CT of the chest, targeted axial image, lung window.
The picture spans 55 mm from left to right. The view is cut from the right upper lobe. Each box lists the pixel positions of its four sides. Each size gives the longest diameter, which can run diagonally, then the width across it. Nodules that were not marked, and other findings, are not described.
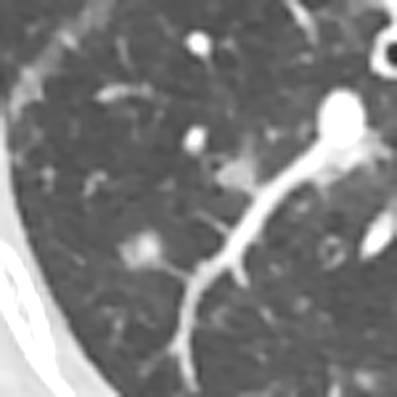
FINDINGS: Two nodules are seen on this slice. (1) 4 mm nodule in the right lung, within left=133, top=239, right=158, bottom=264. (2) Nodule, 5 mm, in the right upper lobe, away from the chest wall, within left=223, top=164, right=258, bottom=190.
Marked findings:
Multiple pulmonary nodules, up to 5 mm here.